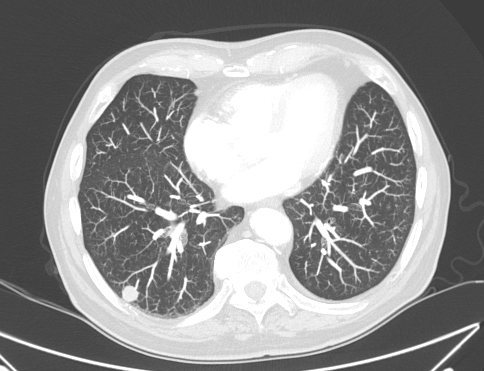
Thoracic CT, contrast-enhanced, axial MIP over 9 mm, lung window settings.
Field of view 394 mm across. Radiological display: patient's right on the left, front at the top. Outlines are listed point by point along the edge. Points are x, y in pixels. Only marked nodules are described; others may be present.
FINDINGS: Solid nodule in the right lower lobe, posteriorly, about 13 x 12 mm. Its edge follows (127, 287) (123, 293) (123, 298) (127, 301) (132, 301) (136, 299) (138, 294) (133, 287).
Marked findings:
Solid nodule in the right lower lobe, 13 mm.